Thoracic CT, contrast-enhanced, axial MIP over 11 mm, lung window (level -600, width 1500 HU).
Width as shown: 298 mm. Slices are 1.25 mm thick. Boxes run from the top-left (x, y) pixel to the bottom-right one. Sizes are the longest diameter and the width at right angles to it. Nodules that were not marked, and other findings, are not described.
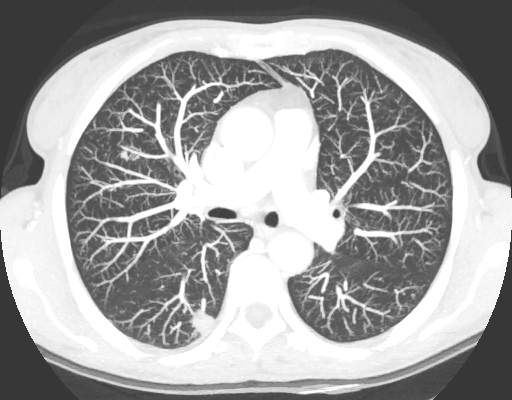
A solid nodule is seen in the right lung, posteriorly; it measures about 15 x 13 mm on this projection. Position: (191, 314) to (215, 335).